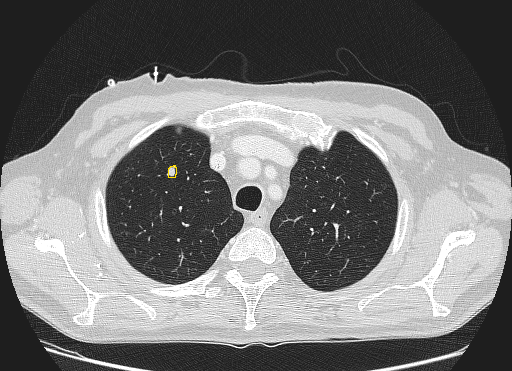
CT of the lungs, contrast-enhanced, transverse slice, lung window (level -450, width 1500 HU).
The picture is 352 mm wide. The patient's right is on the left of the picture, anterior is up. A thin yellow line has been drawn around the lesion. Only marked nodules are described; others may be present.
Solid lung nodule in the right upper lobe, anteriorly, away from the chest wall, about 7 mm.